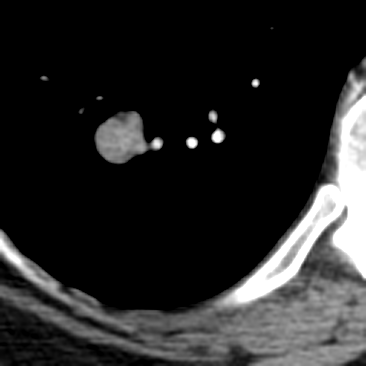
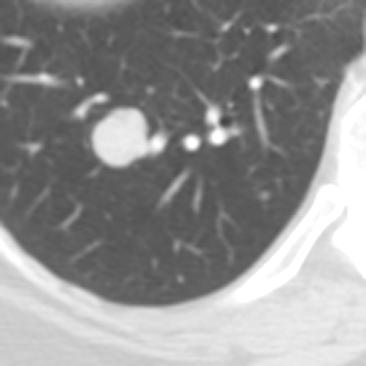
Chest CT, transverse slice, magnified, mediastinal window, then lung window.
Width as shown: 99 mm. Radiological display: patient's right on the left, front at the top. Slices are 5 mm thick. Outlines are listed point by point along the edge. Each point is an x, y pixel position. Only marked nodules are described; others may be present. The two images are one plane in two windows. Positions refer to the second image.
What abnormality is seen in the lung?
Solid nodule in the lung, surrounded by aerated lung, about 18 by 18 mm.
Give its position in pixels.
Its outline runs through (131, 104) (113, 107) (92, 129) (92, 147) (96, 155) (120, 172) (142, 163) (154, 148) (152, 126) (143, 108).